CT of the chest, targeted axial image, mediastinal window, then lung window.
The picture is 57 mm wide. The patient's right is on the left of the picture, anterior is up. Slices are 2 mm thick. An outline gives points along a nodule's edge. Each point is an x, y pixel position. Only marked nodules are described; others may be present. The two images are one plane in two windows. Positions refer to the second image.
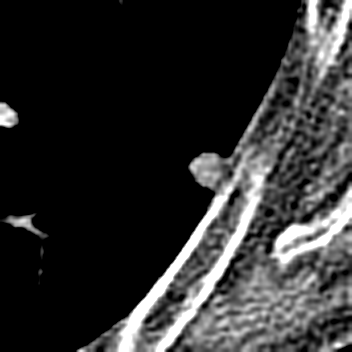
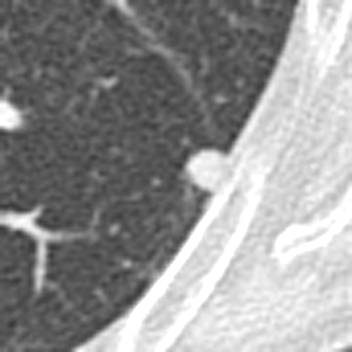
- Findings: There is a solid nodule in the lung, abutting the pleura, measuring about 0.8 x 0.7 cm.
- Appearance: It is dense throughout, with no ground-glass part.
- Position: Its edge follows 223,152 198,152 184,167 193,186 206,195 228,173 232,157.
- Impression: Solid nodule in the lung, 0.8 cm.